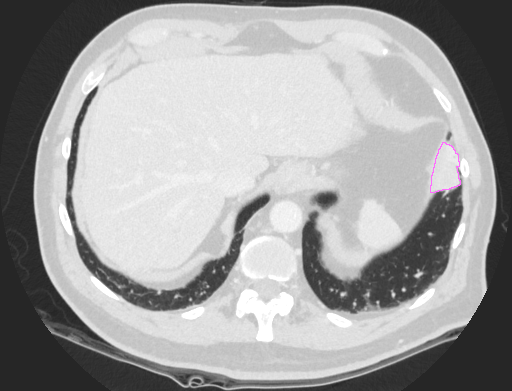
CT of the lungs, axial slice, lung window.
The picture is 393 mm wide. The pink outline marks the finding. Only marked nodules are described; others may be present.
This slice shows a solid mass of about 38 x 22 mm in the lower zone of the left lung, anterior.